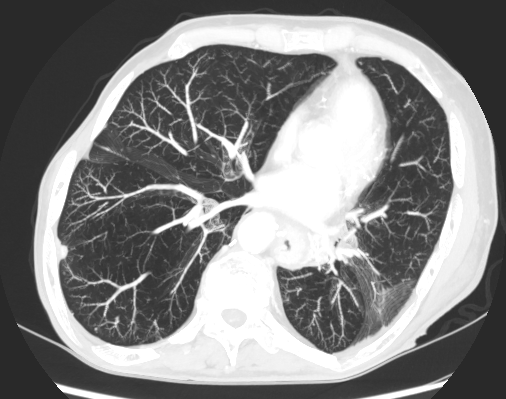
Chest CT, axial MIP over 11 mm, lung window (level -550, width 1400 HU).
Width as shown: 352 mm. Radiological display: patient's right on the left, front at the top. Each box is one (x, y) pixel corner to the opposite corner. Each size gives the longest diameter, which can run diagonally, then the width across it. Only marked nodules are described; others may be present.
Findings: This projection shows an oval solid nodule of about 11 by 8 mm in the right lung. It lies within (59, 245) to (67, 260).
IMPRESSION: Right lung: solid nodule, 11 mm.